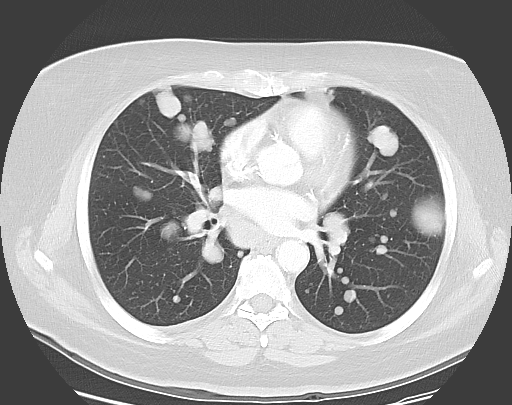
Chest CT, axial image, lung window (level -600, width 1600 HU).
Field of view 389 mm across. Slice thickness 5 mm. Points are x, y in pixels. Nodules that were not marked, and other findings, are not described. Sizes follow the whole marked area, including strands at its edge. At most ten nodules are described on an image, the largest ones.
On this image: This slice shows many lesions. (1) 17 by 10 mm pulmonary nodule in the mid zone of the right lung, at (143, 196). (2) 25 by 20 mm solid pulmonary nodule in the right mid lung, anteriorly, peripheral, at (166, 101). (3) 18 by 14 mm solid pulmonary nodule in the right lung, at (169, 231). (4) 37 by 24 mm irregular mass or group of merging nodules in the right mid lung, anterior, peripheral, at (200, 138). (5) Pulmonary nodule, 13 by 10 mm, in the right mid lung, against the mediastinum or hilum, at (216, 195). (6) 25 by 22 mm pulmonary nodule in the left mid lung, at (337, 225). (7) Pulmonary nodule, 9 mm, in the mid zone of the left lung, posterior, close to the pleura, at (339, 311). (8) Pulmonary nodule, 10 by 8 mm, in the left mid zone, posterior, away from the chest wall, at (351, 295). (9) Pulmonary nodule, 26 by 22 mm, in the mid zone of the left lung, anteriorly, subpleural, at (384, 139). (10) 33 by 26 mm solid lung mass in the left lung, at (428, 217).
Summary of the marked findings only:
Multiple pulmonary lesions in both lungs, up to 37 mm here.